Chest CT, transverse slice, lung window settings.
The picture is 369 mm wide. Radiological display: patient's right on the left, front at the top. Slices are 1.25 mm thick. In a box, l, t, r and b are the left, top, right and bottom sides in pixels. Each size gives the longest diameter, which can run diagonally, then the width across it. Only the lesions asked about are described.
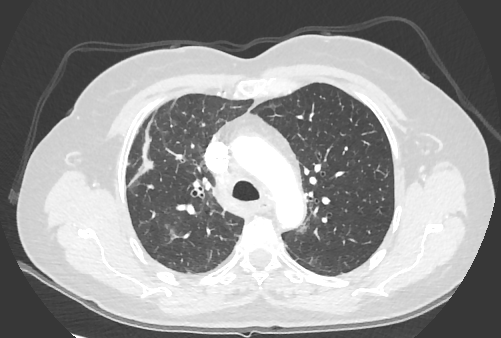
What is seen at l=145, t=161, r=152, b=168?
Solid lesion in the right upper lobe, about 7 x 5 mm.